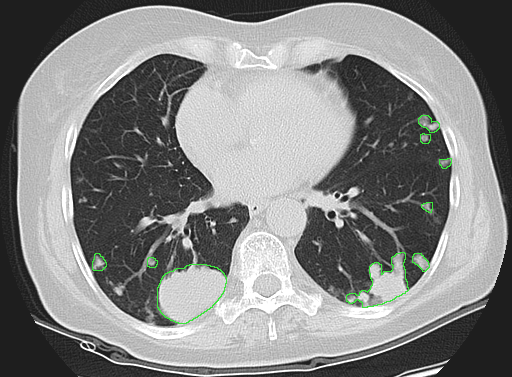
CT of the chest, transverse slice, lung window (level -450, width 1500 HU).
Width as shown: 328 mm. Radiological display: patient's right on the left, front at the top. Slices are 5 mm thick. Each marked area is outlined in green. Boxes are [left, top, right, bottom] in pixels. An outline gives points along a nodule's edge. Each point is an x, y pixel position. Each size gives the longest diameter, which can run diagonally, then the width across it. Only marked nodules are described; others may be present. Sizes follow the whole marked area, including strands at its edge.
FINDINGS: At least nine lesions are seen on this slice. (1) 1.0 x 0.9 cm nodule in the lower zone of the right lung, posteriorly, against the costal pleura, within [93, 254, 105, 269]. (2) 0.6 x 0.6 cm nodule in the right lower lung, posteriorly, away from the chest wall, within [148, 258, 156, 266]. (3) 4.7 x 3.4 cm solid lung mass in the right lower lobe, posteriorly, outline 219,270 205,265 190,265 184,269 177,269 166,274 158,288 158,306 161,311 171,319 185,322 211,306 222,292 225,278. (4) 4.7 x 2.7 cm irregular mass or group of merging nodules in the left lower lobe, posterior, outline 404,254 393,257 393,270 382,275 380,265 373,264 371,289 359,296 350,294 347,300 358,298 366,306 404,292. (5) Nodule, 1.2 x 0.8 cm, in the left lung, posteriorly, outline 415,254 413,257 413,261 424,270 428,266 427,262 420,254. (6) Nodule, 0.6 x 0.6 cm, in the left lower lung, peripheral, within [421, 134, 429, 142]. (7) 0.6 x 0.5 cm nodule in the left lung, posterior, within [422, 203, 431, 211]. (8) Nodule, 1.4 x 0.8 cm, in the left lower lung, anterior, abutting the pleura, outline 419,119 419,122 422,125 426,126 430,131 433,131 438,127 438,124 436,122 431,123 430,119 427,116 422,116. (9) Nodule, 0.7 x 0.5 cm, in the left lower zone, within [440, 159, 450, 167].
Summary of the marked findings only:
Multiple pulmonary lesions in both lungs, up to 4.7 cm here.